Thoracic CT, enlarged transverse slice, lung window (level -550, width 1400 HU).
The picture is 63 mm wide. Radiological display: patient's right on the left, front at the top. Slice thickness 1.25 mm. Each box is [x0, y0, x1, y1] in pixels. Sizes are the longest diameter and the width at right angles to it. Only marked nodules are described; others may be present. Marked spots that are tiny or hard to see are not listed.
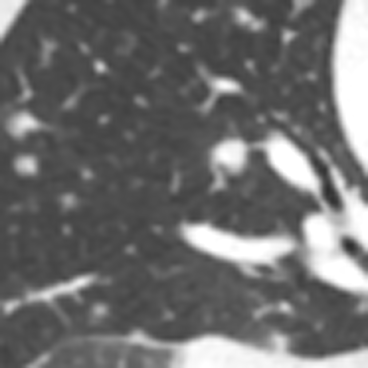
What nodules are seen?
This slice shows at least three nodules. (1) Nodule, 5 mm, subpleural, within [8, 111, 39, 140]. (2) 4 mm nodule, within [16, 152, 39, 177]. (3) 7 mm solid nodule, within [214, 136, 248, 177].